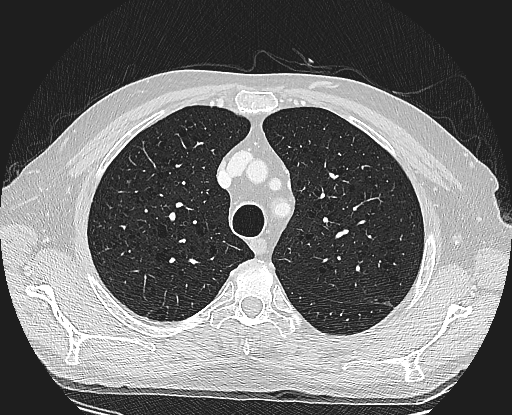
CT of the lungs with intravenous contrast, seven axial slices from top to bottom, lung window.
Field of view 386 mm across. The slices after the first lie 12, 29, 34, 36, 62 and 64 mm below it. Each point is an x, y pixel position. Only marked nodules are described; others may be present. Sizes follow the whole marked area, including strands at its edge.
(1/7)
No nodule is recorded at this level.
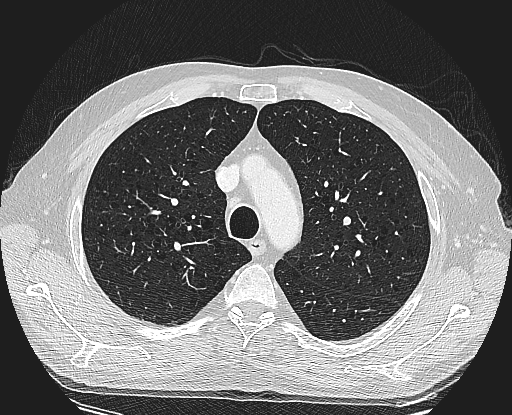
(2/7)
No nodule is recorded at this level.
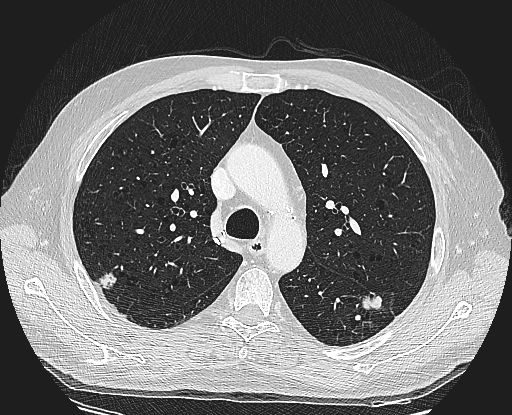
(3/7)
There are two pulmonary nodules on this slice. (1) 1.5 x 1.3 cm nodule in the right upper lung, posteriorly, at (108, 280). (2) 1.8 x 1.3 cm mass in the left lung, posterior, at (377, 301).
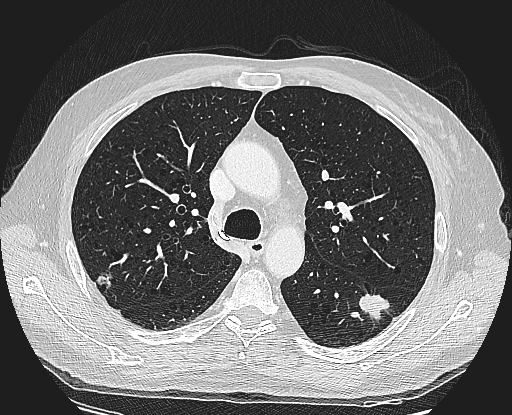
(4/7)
Two nodules are seen on this slice. (1) 1.2 x 1.1 cm nodule in the right upper lung, posteriorly, at (102, 280). (2) 2.3 x 1.8 cm mass in the left lung, posterior, at (373, 305).
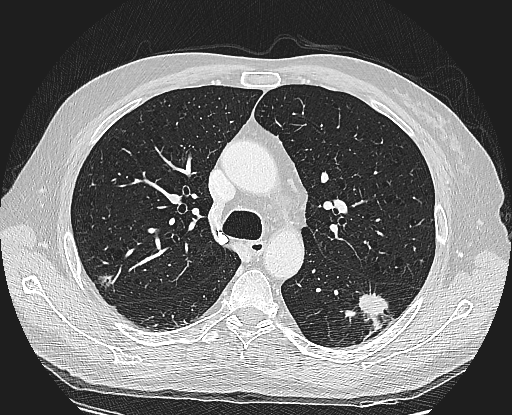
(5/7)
Two nodules are seen on this slice. (1) Nodule, 1.4 x 1.0 cm, in the upper zone of the right lung, posteriorly, at (106, 282). (2) Mass, 3.0 x 2.0 cm, in the left lung, posteriorly, at (373, 305).
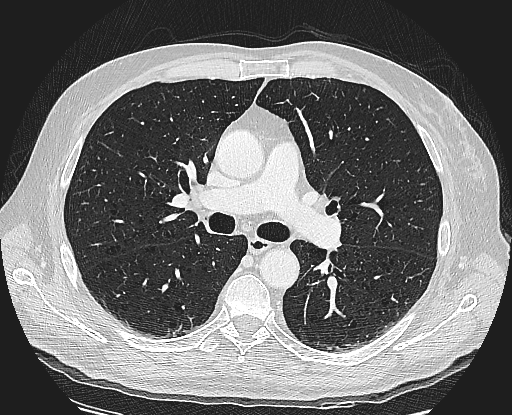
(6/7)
No nodule is recorded at this level.
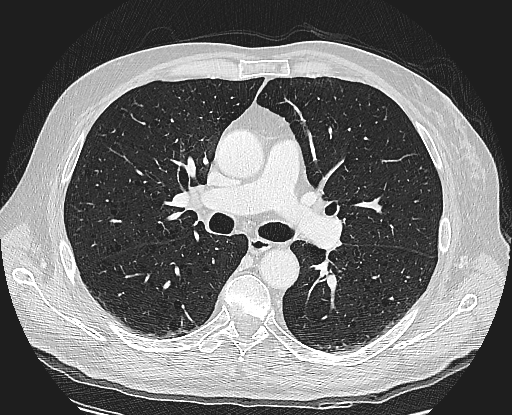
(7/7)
No nodule is recorded at this level.
Summary: These slices show two nodules, one in each lung.